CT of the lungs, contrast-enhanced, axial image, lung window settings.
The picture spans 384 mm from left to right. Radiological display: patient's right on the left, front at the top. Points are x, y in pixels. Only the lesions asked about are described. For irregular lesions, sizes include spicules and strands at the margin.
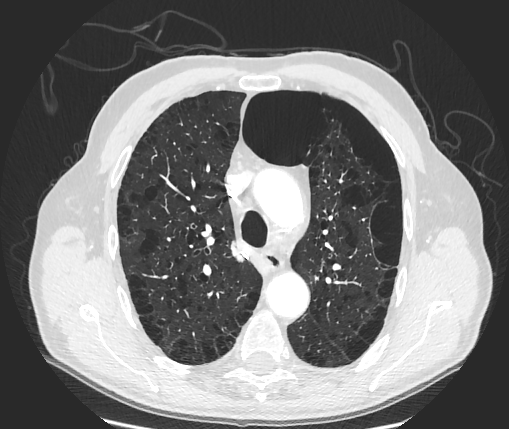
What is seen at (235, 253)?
Irregular nodule or cluster of touching nodules in the right upper lobe, against the mediastinum or hilum, about 19 by 8 mm.